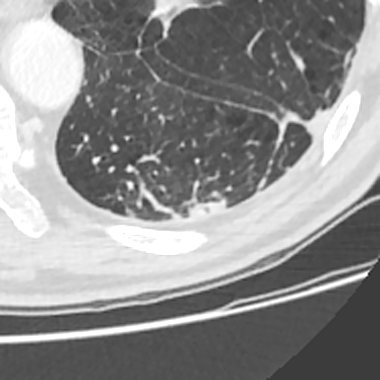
CT of the chest, enlarged axial image, lung window.
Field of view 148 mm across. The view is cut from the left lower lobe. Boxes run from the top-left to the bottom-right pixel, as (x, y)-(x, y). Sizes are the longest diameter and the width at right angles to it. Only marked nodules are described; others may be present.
- Findings: A solid lesion is seen in the left lower lobe; it measures about 1.5 x 0.5 cm on this slice. It is larger on the slices above.
- Position: (191, 201)-(227, 218).